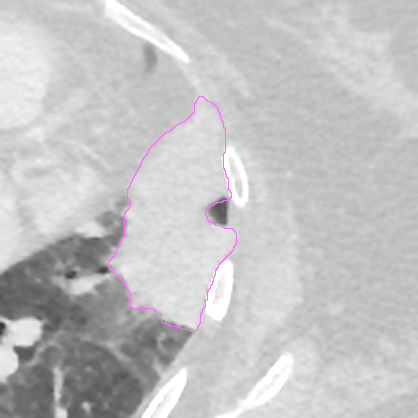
CT of the lungs, axial image, magnified, lung window settings.
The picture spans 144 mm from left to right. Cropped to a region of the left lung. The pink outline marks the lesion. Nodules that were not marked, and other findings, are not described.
Findings: Solid mass in the left lung, abutting the pleura, about 80 x 43 mm. It is dense throughout, with no ground-glass part.